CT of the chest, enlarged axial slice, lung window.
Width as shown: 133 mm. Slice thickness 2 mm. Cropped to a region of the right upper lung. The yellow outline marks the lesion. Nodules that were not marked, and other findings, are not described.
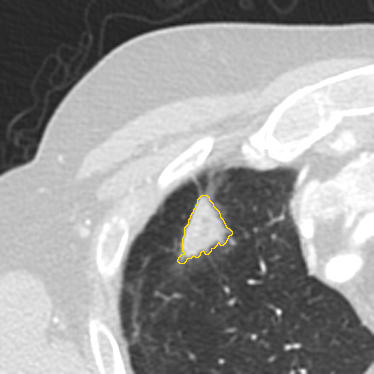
Findings: Solid pulmonary nodule in the right upper lung, close to the pleura, about 25 x 15 mm. It is of uniform soft-tissue density and hides the vessels within it.